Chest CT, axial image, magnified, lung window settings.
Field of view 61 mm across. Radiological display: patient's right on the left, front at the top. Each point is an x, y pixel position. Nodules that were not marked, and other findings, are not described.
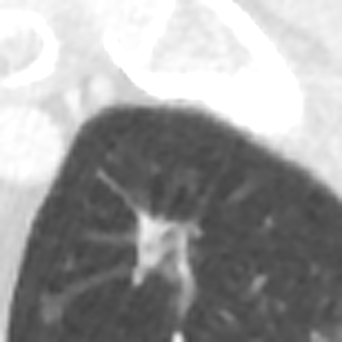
{"findings": "Solid nodule in the lung, away from the chest wall, about 0.8 x 0.7 cm.", "position": "(154, 252).", "impression": "0.8 cm solid nodule in the lung."}